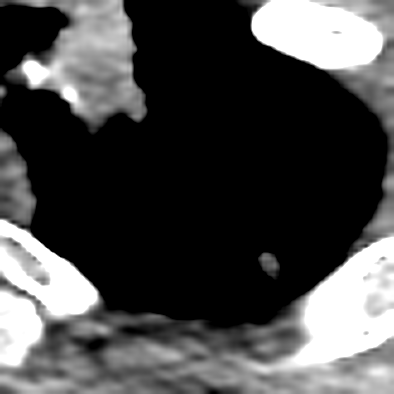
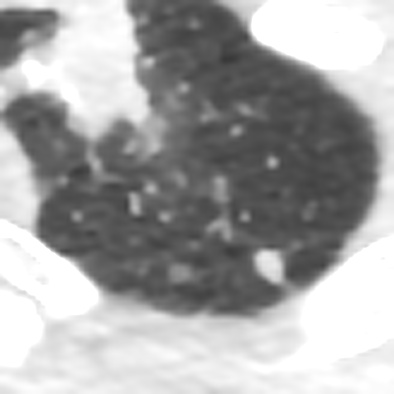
Thoracic CT, enlarged axial slice, shown in a soft-tissue window and a lung window.
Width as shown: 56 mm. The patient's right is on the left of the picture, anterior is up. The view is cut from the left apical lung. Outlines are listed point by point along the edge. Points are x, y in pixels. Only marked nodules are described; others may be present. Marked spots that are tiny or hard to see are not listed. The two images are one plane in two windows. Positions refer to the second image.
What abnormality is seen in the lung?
There is a nodule in the left apical zone, measuring about 5 mm.
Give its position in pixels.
Its outline runs through (267, 250) (260, 256) (260, 276) (280, 282) (287, 257).